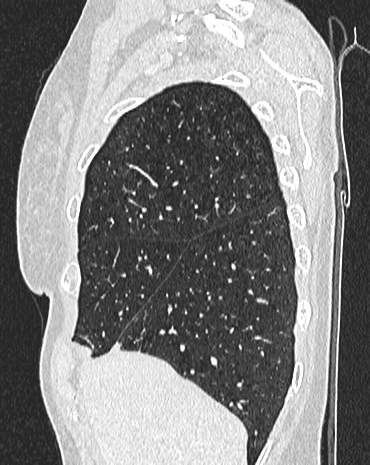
Thoracic CT with intravenous contrast, sagittal reformatted image, lung window (level -500, width 1500 HU).
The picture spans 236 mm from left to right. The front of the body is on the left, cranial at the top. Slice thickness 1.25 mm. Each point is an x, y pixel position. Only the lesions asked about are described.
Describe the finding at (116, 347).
Solid nodule in the lower zone, anteriorly, about 6 by 4 mm. It is dense throughout, with no ground-glass part.